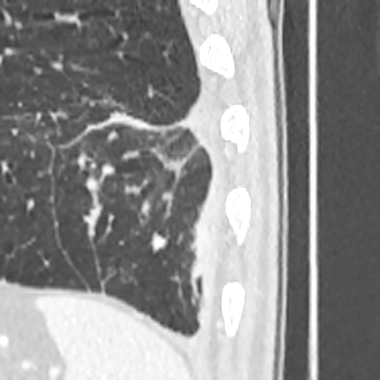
CT of the chest, magnified sagittal reformatted image, lung window (level -600, width 1600 HU).
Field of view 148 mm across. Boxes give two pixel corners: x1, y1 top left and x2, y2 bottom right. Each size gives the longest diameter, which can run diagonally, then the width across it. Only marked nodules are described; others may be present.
Description: There is an elongated opacity in the lung, measuring about 42 x 10 mm. It is of uniform soft-tissue density and hides the vessels within it. Its bounding box is x1=195 y1=193 x2=221 y2=301.
Conclusion: 42 mm band-like opacity in the lung.